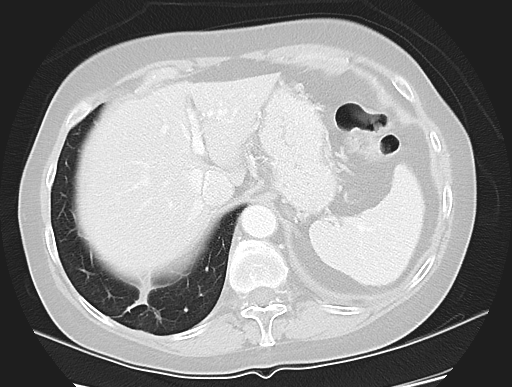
CT of the lungs, contrast-enhanced, axial image, lung window (level -450, width 1500 HU).
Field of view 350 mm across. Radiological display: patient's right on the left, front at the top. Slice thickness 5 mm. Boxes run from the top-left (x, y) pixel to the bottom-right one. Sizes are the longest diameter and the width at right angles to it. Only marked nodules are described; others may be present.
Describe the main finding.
There is a solid nodule in the right basal lung, posteriorly, measuring about 14 by 9 mm.
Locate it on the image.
It lies within (134, 290) to (148, 305).